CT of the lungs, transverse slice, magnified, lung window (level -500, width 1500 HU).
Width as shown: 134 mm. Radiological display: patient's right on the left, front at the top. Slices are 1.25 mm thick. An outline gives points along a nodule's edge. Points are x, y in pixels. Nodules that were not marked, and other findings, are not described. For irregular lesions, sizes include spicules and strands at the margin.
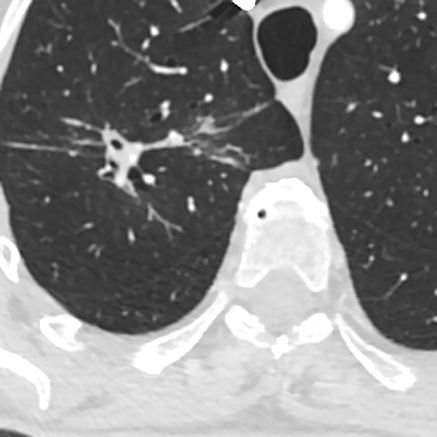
- Findings: There is a solid mass in the lung, measuring about 25 x 12 mm. It is larger on the slices above.
- Position: Its outline runs through (183, 135) (174, 131) (157, 144) (131, 144) (124, 140) (123, 148) (111, 148) (107, 157) (115, 163) (116, 174) (126, 181) (146, 151) (180, 147) (185, 141).